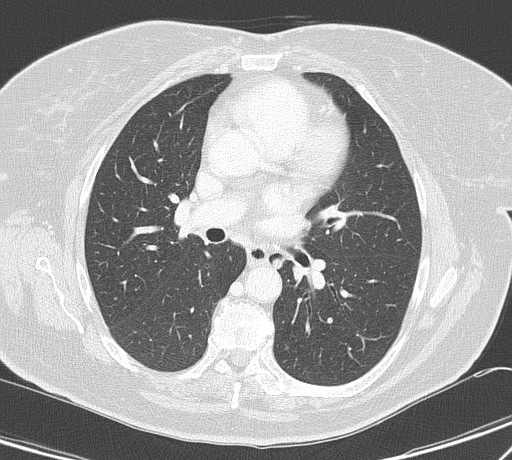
CT of the lungs, axial image, lung window.
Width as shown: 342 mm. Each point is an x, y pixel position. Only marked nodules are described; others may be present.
- Findings: Nodule in the mid zone of the left lung, posteriorly, away from the chest wall, about 5 mm.
- Position: (331, 320).
- Impression: 5 mm nodule in the mid zone of the left lung.